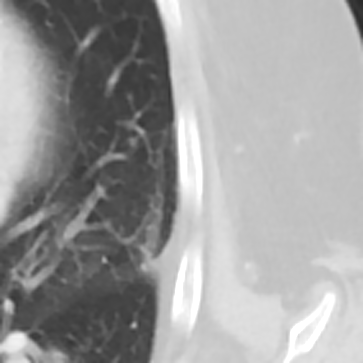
Thoracic CT, five enlarged axial slices from top to bottom, lung window (level -500, width 1500 HU).
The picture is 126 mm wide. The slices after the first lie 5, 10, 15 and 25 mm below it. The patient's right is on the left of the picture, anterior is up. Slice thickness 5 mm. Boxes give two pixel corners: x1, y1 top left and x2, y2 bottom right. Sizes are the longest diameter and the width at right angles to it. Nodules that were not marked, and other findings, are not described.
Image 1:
This slice shows a solid mass of about 24 x 9 mm in the lung. Location on the image: x1=128 y1=184 x2=157 y2=247.
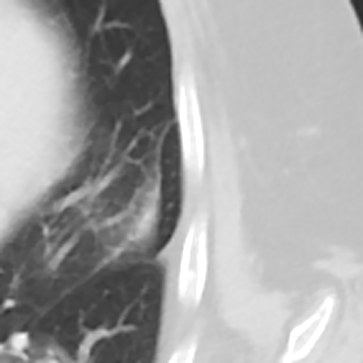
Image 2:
Solid mass in the lung, about 24 x 9 mm. Position: x1=128 y1=184 x2=157 y2=247.
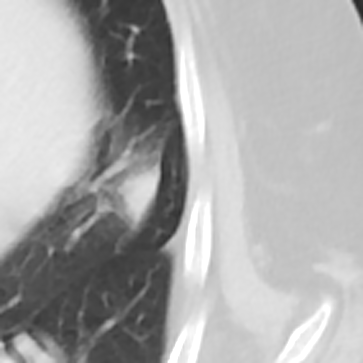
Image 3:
Solid mass in the lung, about 22 x 14 mm. Its bounding box is x1=118 y1=166 x2=160 y2=226.
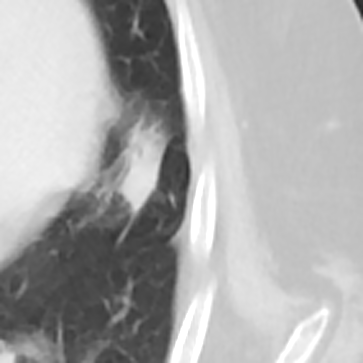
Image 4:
Solid mass in the lung, about 35 x 17 mm. Location on the image: x1=115 y1=115 x2=172 y2=214.
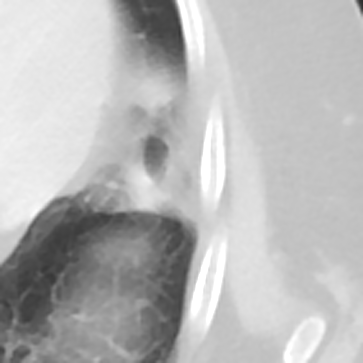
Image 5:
There is a solid mass in the lung, measuring about 21 x 19 mm. It lies within x1=133 y1=56 x2=188 y2=113.
IMPRESSION: Mass in the lung, up to 35 mm on these images.